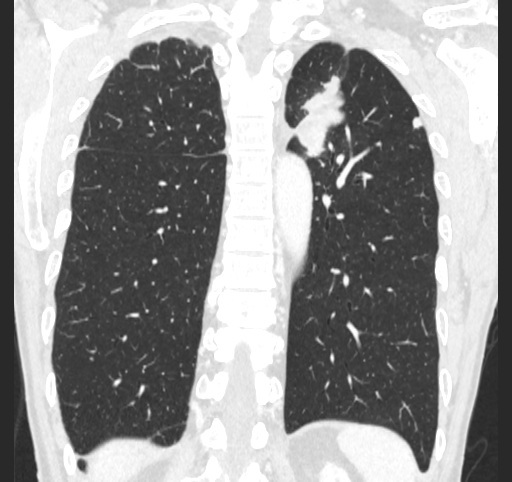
CT of the lungs, coronal reformat, lung window (level -550, width 1400 HU).
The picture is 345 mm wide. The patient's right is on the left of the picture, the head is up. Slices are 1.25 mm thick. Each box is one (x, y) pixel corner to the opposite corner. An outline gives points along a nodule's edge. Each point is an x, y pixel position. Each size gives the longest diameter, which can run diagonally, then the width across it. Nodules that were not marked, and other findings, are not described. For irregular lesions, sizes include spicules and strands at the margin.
Description: This plane shows at least two lesions. (1) 5.6 x 2.8 cm irregular mass or group of merging nodules in the left upper lobe, outline 338,78 332,78 324,93 313,96 305,104 309,114 295,128 310,155 321,151 325,132 343,118 335,95. (2) Solid nodule, 0.6 x 0.5 cm, in the left upper zone, within (414, 119) to (421, 127).
Summary: Multiple pulmonary lesions in the left lung, up to 5.6 cm here.